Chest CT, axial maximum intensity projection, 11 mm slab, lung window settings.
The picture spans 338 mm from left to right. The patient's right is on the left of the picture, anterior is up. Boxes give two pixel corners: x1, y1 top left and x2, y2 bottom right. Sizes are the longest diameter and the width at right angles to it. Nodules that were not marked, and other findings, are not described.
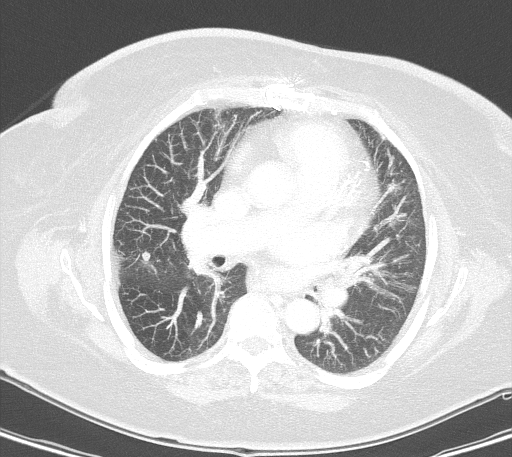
This projection shows a solid nodule of about 0.8 x 0.6 cm in the mid zone of the right lung. Position: x1=142 y1=250 x2=150 y2=261.